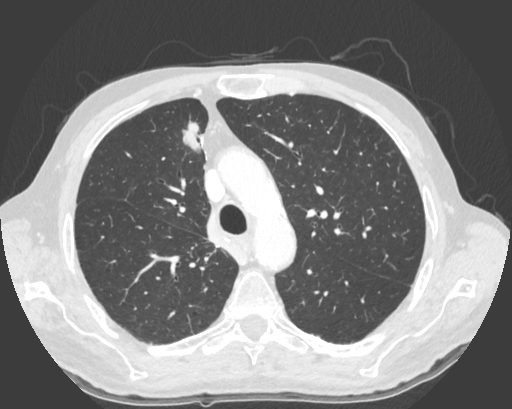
CT of the chest, whole-chest slice followed by magnified views.
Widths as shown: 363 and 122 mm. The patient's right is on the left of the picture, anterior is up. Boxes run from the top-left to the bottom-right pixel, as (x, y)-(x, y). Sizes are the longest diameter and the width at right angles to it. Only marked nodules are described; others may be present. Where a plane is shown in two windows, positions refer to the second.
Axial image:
There is a solid nodule in the right upper lobe, anteriorly, against the mediastinum or hilum, measuring about 24 x 14 mm. Position: (182, 120)-(200, 153).
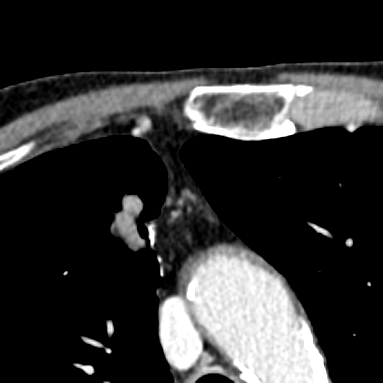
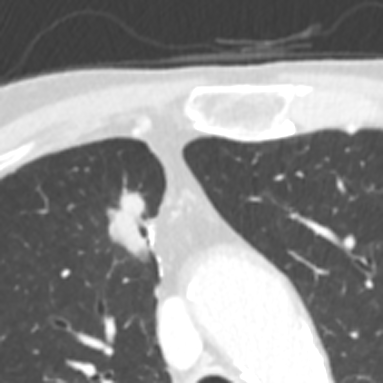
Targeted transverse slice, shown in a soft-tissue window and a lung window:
A solid nodule is seen in the lung, against the mediastinum or hilum; it measures about 24 x 14 mm on this slice. It is of soft-tissue attenuation, about 40 HU. Location on the image: (107, 187)-(148, 262).
Impression: Solid nodule in the right upper lobe, up to 24 mm on these images.